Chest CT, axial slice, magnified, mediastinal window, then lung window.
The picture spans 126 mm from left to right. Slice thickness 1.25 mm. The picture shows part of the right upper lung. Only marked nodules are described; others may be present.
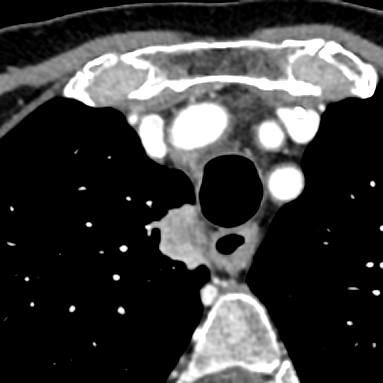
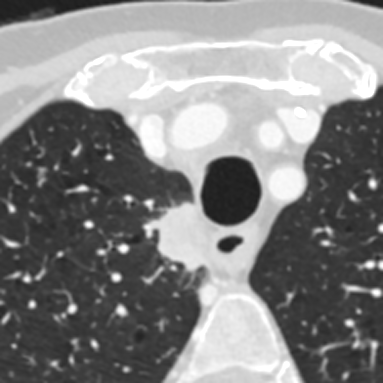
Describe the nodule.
A solid nodule is seen in the right upper zone, against the mediastinum or hilum; it measures about 22 x 18 mm on this slice.
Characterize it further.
It is of uniform soft-tissue density and hides the vessels within it. It is of soft-tissue attenuation, about 120 HU.